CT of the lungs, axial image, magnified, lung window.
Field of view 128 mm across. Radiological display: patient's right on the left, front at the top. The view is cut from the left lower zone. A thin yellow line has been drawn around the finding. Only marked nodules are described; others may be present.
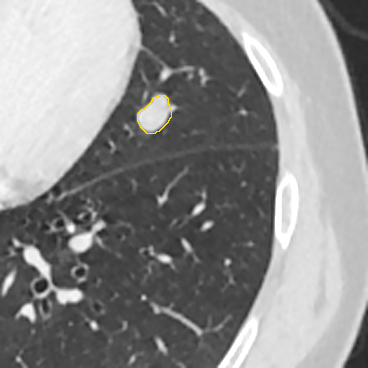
A solid lung nodule is seen in the lower zone of the left lung; it measures about 13 x 10 mm on this slice. It is dense throughout, with no ground-glass part.